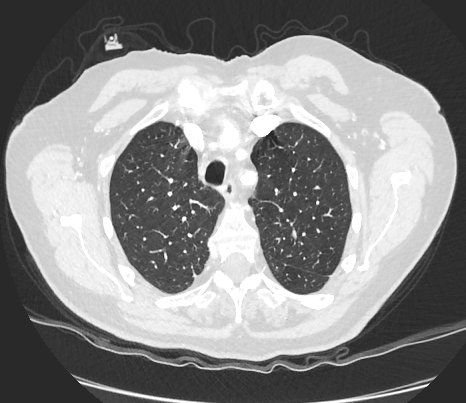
CT of the chest with intravenous contrast, axial slice through the upper lungs, lung window settings.
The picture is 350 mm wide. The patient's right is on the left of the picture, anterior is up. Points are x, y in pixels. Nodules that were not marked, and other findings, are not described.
Solid nodule in the left upper lung, about 0.7 x 0.4 cm. Location on the image: (294, 234).